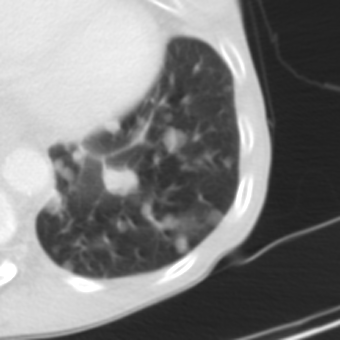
Chest CT, series of four enlarged axial images, cranial to caudal, lung window settings.
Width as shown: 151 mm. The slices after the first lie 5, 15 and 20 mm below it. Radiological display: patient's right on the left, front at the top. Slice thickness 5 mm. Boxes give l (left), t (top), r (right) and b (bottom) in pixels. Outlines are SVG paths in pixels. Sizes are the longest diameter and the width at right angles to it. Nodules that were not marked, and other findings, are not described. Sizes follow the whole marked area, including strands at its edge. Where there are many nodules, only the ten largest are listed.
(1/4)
Numerous pulmonary nodules are seen on this slice. (1) 10 by 9 mm nodule, abutting the pleura, outline M54 194L47 201L45 209L58 215L63 206V198L59 194Z. (2) Nodule, 12 by 5 mm, outline M57 159L55 162L57 170L67 181L74 179L72 170L65 166L61 158Z. (3) Nodule, 7 mm, within l=71, t=149, r=84, b=164. (4) Nodule, 8 by 6 mm, outline M104 128L113 135H117L120 131V125L117 122Z. (5) 18 by 15 mm solid nodule, away from the chest wall, outline M103 169L102 182L108 193L113 195L130 193L133 195L137 191L138 180L133 169Z. (6) 6 mm nodule, within l=116, t=219, r=127, b=232. (7) 18 by 10 mm irregular nodule or cluster of touching nodules, outline M143 207V215L162 232H170L175 229L178 221L174 214L168 213L160 222H156L153 219L151 206L147 204Z. (8) Nodule, 12 by 11 mm, away from the chest wall, outline M171 128L165 133L163 143L166 150L177 151L182 148L189 138L184 132Z. (9) Nodule, 8 mm, outline M176 238L174 242L175 250L178 253H185L189 247L187 239Z. (10) Nodule, 8 mm, outline M222 212L213 209L208 214L207 221L211 225L216 224L221 219Z.
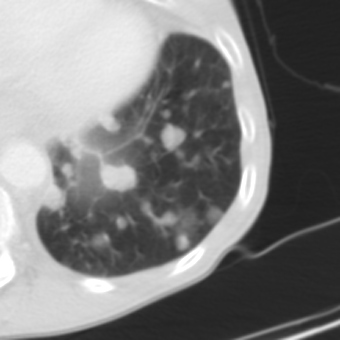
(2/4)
Numerous pulmonary nodules are seen on this slice. (1) Nodule, 11 by 9 mm, against the costal pleura, outline M60 188L53 186L49 189L44 198V206L47 209H57L63 206L65 193Z. (2) Nodule, 10 by 8 mm, outline M109 235L94 237L91 240V248L97 251L107 248Z. (3) 10 by 10 mm nodule, outline M110 114L103 121L107 129L106 135L118 132L124 126L115 116Z. (4) Solid nodule, 19 by 14 mm, away from the chest wall, outline M100 166V180L104 187L110 190H119L122 193L135 188V170L132 172L122 166L115 165Z. (5) 7 by 5 mm nodule, within l=116, t=216, r=126, b=231. (6) Cluster of touching nodules or irregular nodule, 19 by 9 mm, outline M141 204V210L156 224L172 226L176 229L178 219L174 213L164 212L157 216L151 212L149 202Z. (7) 16 by 12 mm irregular nodule or cluster of touching nodules, surrounded by aerated lung, outline M164 126L160 133L162 145L167 148L177 146L179 148L174 154L182 157L183 154L179 146L185 137L184 131L173 125Z. (8) 8 mm nodule, outline M188 236L176 238L175 245L179 251H184L190 246Z. (9) Nodule, 10 by 9 mm, outline M188 212L182 216V223L192 232L202 224L196 213Z. (10) 8 mm nodule, outline M213 207L210 212V221L216 223L222 218L224 211L218 207Z.
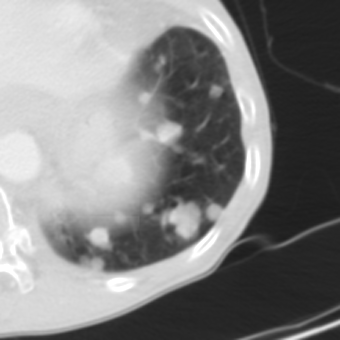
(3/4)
This slice shows nine pulmonary nodules. (1) 12 by 7 mm nodule, in contact with the chest wall pleura, outline M80 256L79 261L94 270H101L104 262L96 255L90 258Z. (2) Nodule, 14 by 11 mm, outline M85 235V240L94 248H99L109 253L112 252L110 243L107 240L106 227H99Z. (3) 6 mm nodule, within l=115, t=213, r=126, b=225. (4) Nodule, 6 mm, within l=141, t=94, r=152, b=105. (5) 10 by 5 mm nodule, peripheral, within l=154, t=55, r=167, b=75. (6) Nodule, 16 by 12 mm, away from the chest wall, outline M161 123L157 128V140L169 147L174 154H179L181 152L179 142L182 135L180 126L178 124Z. (7) Nodule, 20 by 17 mm, outline M180 198L171 210L157 217L179 237L192 240L198 234L201 213L194 202Z. (8) 9 by 7 mm nodule, outline M221 205L213 204L207 210V217L211 221L216 220L221 215L223 210Z. (9) Nodule, 8 by 6 mm, outline M221 86H215L208 97L220 98L223 94Z.
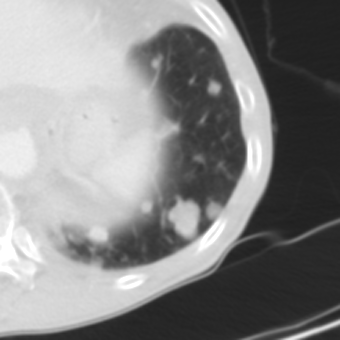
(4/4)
Five nodules are seen on this slice. (1) 10 by 8 mm nodule, outline M96 227L89 232L88 240L100 245L107 240L109 231L102 227Z. (2) Nodule, 6 by 4 mm, within l=152, t=57, r=162, b=68. (3) 20 by 15 mm nodule, outline M177 198L176 203L165 214L173 223L175 231L180 237L193 240L198 235L201 223L198 218V207L191 200L183 201Z. (4) Nodule, 7 mm, within l=208, t=80, r=220, b=95. (5) Nodule, 9 by 7 mm, outline M218 202H212L207 209V218L211 221H214L223 209V206Z.
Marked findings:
Multiple pulmonary nodules.